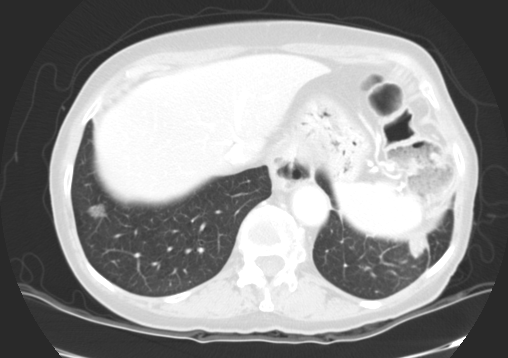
CT of the chest with intravenous contrast, an overview slice, then enlarged views.
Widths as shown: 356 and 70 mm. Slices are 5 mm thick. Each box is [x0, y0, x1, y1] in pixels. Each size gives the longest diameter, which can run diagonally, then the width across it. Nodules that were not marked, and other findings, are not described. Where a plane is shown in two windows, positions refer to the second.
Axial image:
This slice shows two pulmonary nodules. (1) Nodule, 1.4 x 1.1 cm, in the basal zone of the right lung, within [88, 204, 107, 217]. (2) Solid mass, 1.7 x 1.5 cm, in the left lower zone, within [409, 235, 428, 257].
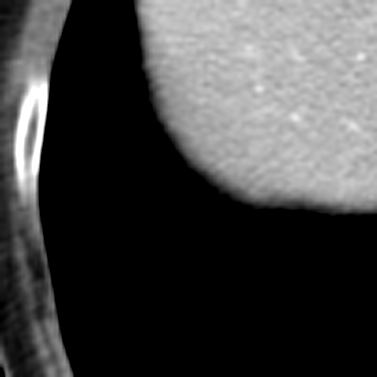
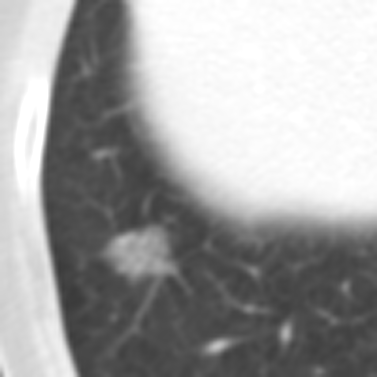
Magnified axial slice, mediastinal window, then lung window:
A nodule is seen in the lung; it measures about 1.4 x 1.1 cm on this slice. Location on the image: [106, 226, 180, 278].
Summary: These slices show two nodules, one in each lung.